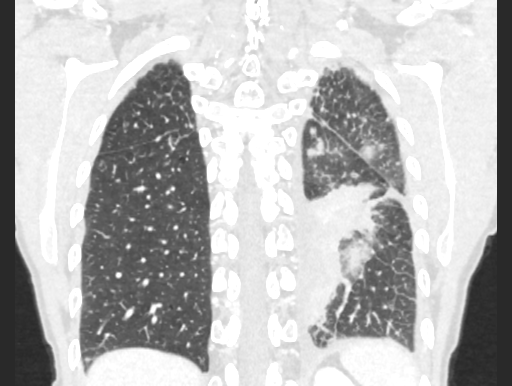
Thoracic CT with intravenous contrast, coronal reconstruction, lung window (level -550, width 1400 HU).
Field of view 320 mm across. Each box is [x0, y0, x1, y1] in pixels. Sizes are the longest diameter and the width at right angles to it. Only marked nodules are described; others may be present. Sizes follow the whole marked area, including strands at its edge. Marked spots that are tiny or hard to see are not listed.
Findings: At least three lesions are seen on this plane. (1) Solid nodule, 5 mm, in the left upper zone, within [310, 128, 316, 134]. (2) Group of merging nodules or irregular mass, 93 by 54 mm, in the left lung, within [297, 183, 411, 297]. (3) Lesion, 11 by 9 mm, in the left lung, within [361, 146, 375, 159].
IMPRESSION: Multiple pulmonary lesions in the left lung, up to 93 mm here.